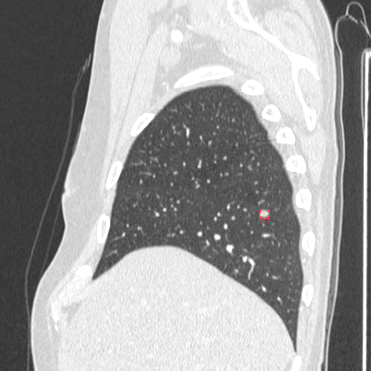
CT of the lungs, contrast-enhanced, sagittal reformat, lung window settings.
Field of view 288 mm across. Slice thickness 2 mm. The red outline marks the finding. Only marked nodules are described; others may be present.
This plane shows a solid nodule of about 7 mm in the lung, posterior.